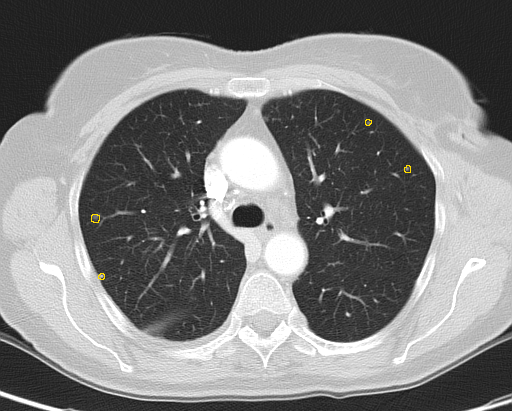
Thoracic CT, contrast-enhanced, axial image, lung window.
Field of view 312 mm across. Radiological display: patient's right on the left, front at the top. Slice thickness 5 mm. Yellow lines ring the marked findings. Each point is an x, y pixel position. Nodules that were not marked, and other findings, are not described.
Findings: This slice shows four pulmonary nodules. (1) 4 mm nodule in the right upper lung, close to the pleura, at (95, 218). (2) Nodule, 3 mm, in the right upper lung, posterior, against the costal pleura, at (101, 276). (3) Nodule, 3 mm, in the left upper lung, anteriorly, subpleural, at (368, 122). (4) Nodule, 4 mm, in the upper zone of the left lung, subpleural, at (407, 169).
Conclusion: Four pulmonary nodules in both lungs, the largest 4 mm on this slice.